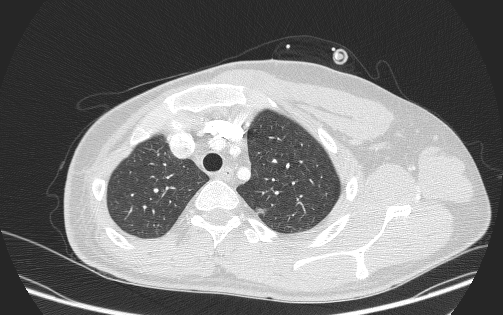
CT of the chest, contrast-enhanced, five axial slices from top to bottom, lung window settings.
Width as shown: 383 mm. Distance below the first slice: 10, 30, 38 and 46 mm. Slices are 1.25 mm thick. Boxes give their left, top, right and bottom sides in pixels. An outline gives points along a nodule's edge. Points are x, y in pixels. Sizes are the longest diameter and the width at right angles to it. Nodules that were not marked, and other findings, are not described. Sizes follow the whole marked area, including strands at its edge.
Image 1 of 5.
A subsolid nodule is seen in the left upper lung, posterior; it measures about 0.7 x 0.5 cm on this slice. This slice passes near its upper edge. It lies within left=255, top=207, right=264, bottom=213.
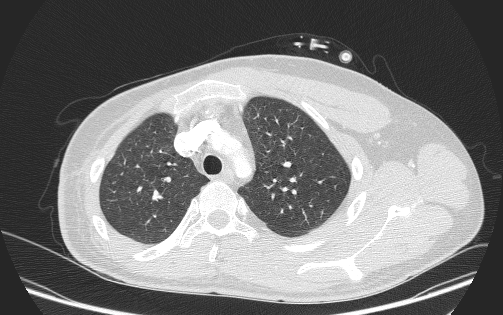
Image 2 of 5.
No nodule is marked on this slice.
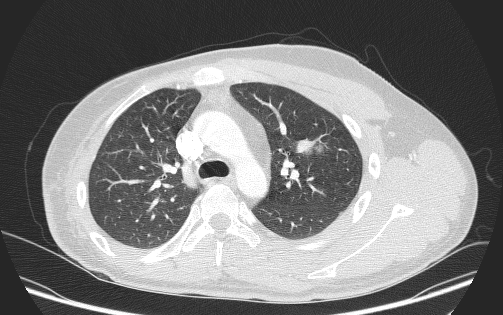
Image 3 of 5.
A solid nodule is seen in the left lung; it measures about 1.9 x 1.1 cm on this slice. Its edge follows (298, 149) (298, 152) (304, 152) (308, 154) (311, 154) (313, 151) (315, 152) (322, 151) (321, 145) (311, 146) (309, 141) (303, 141) (300, 144).
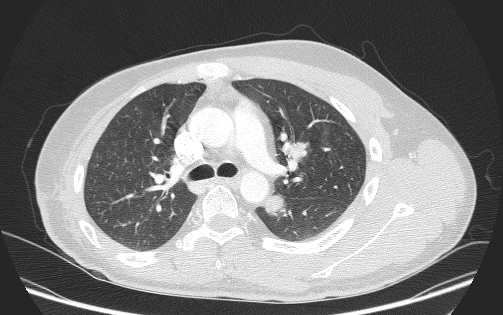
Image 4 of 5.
There are two pulmonary nodules on this slice. (1) Solid nodule, 1.8 x 1.1 cm, in the mid zone of the left lung, posterior, outline (284, 197) (271, 197) (267, 202) (265, 211) (266, 212) (275, 211) (279, 207) (282, 206) (284, 204). (2) Solid nodule, 2.2 x 1.6 cm, in the left lung, outline (311, 142) (286, 143) (284, 151) (287, 154) (299, 160) (300, 157) (302, 157) (307, 153) (307, 149) (311, 146).
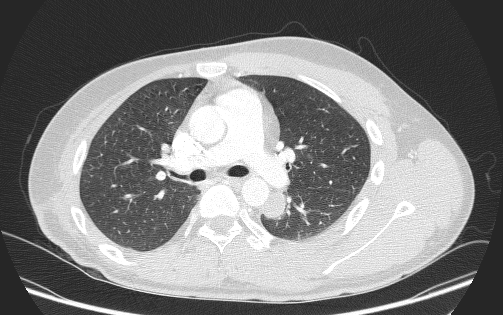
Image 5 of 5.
This slice shows a solid nodule of about 2.0 x 1.5 cm in the left mid lung, posteriorly, against the mediastinum or hilum. It is of uniform soft-tissue density and hides the vessels within it. Outline: (279, 193) (272, 196) (265, 205) (264, 213) (267, 216) (277, 218) (282, 213) (284, 209) (284, 198).
Impression: Three nodules are seen on these slices in the left lung.